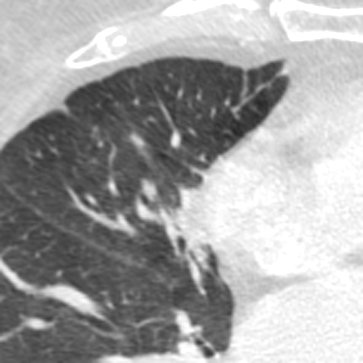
CT of the chest, enlarged axial image, lung window.
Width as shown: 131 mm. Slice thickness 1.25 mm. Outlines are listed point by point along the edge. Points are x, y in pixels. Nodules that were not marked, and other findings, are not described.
A solid mass is seen in the lung; it measures about 31 by 16 mm on this slice. It is larger on the slices below. Its edge follows (185, 187) (183, 201) (179, 206) (170, 209) (164, 205) (166, 214) (187, 251) (207, 269) (212, 269) (208, 248) (208, 227) (203, 212) (203, 188).